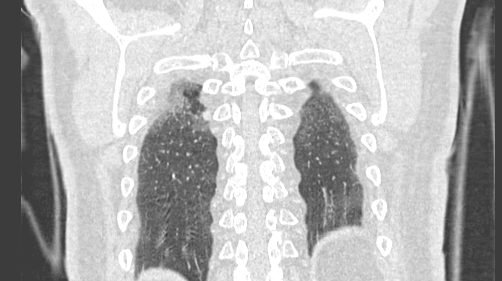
CT of the chest with intravenous contrast, coronal reformat, lung window.
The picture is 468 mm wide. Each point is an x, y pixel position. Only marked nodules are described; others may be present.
FINDINGS: There is a solid pulmonary nodule in the right mid lung, measuring about 0.9 x 0.7 cm. It is dense throughout, with no ground-glass part. Location on the image: (207, 116).
Conclusion: Solid pulmonary nodule in the right mid lung, 0.8 cm in average diameter.